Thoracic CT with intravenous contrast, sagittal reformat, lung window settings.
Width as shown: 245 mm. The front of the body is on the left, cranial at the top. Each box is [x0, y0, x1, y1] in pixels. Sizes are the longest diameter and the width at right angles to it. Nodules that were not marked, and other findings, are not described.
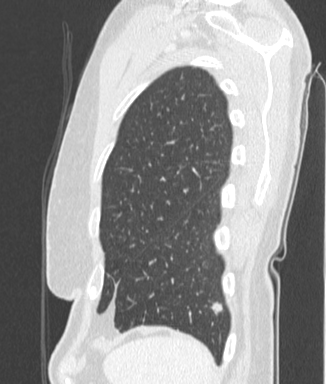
A solid nodule is seen in the lower lobe; it measures about 9 mm on this plane. Its bounding box is [212, 303, 222, 311].